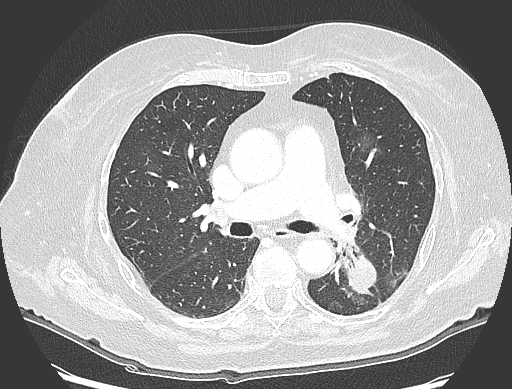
Chest CT, transverse slice at the level of the middle lung zones, lung window.
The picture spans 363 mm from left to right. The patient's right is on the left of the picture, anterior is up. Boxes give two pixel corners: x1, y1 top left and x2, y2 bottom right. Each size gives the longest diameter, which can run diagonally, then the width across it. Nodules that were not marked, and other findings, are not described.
Findings: A solid mass is seen in the left mid lung, posteriorly; it measures about 29 x 21 mm on this slice. It lies within x1=348 y1=256 x2=376 y2=295.